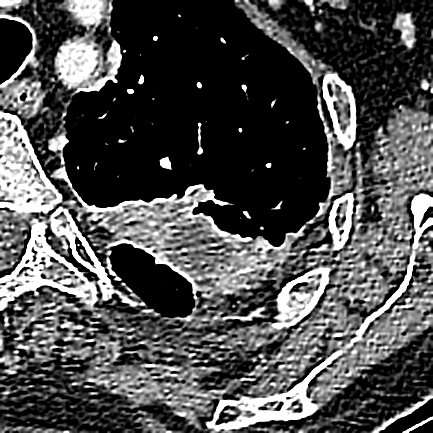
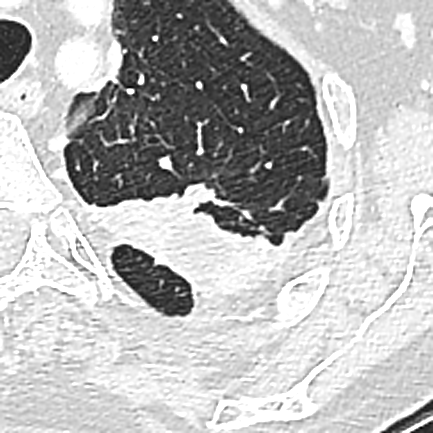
CT of the lungs, targeted axial image, mediastinal window, then lung window.
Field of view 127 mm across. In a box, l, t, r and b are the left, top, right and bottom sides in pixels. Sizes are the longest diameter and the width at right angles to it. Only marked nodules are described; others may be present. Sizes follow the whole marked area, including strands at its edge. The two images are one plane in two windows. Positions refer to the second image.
FINDINGS: There is a solid mass in the lung, measuring about 73 x 38 mm. It is of soft-tissue attenuation, about 80 HU. Position: l=81, t=187, r=327, b=316.
IMPRESSION: 73 mm solid mass in the lung.